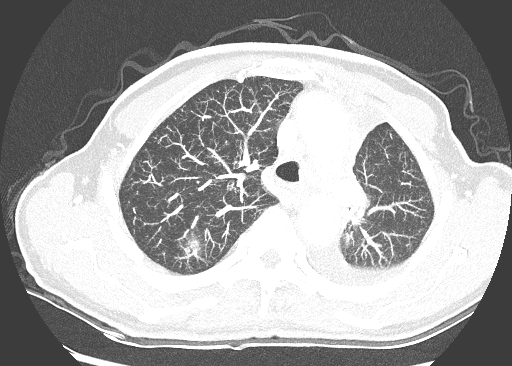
CT of the lungs, contrast-enhanced, axial maximum intensity projection, 11 mm slab, lung window (level -600, width 1600 HU).
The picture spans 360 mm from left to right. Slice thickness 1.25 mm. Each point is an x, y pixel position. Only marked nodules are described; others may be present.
- Findings: Nodule in the upper zone of the right lung, posteriorly, about 15 by 11 mm.
- Position: (195, 244).
- Impression: Upper zone of the right lung: nodule, 15 mm.